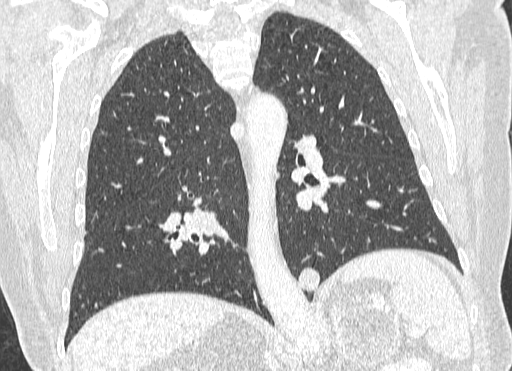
CT of the chest, coronal reformat, lung window.
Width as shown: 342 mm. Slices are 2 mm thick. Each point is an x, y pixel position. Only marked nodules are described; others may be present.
This plane shows a rounded solid pulmonary nodule of about 17 by 16 mm in the basal zone of the left lung. It is of uniform soft-tissue density and hides the vessels within it. Location on the image: (309, 280).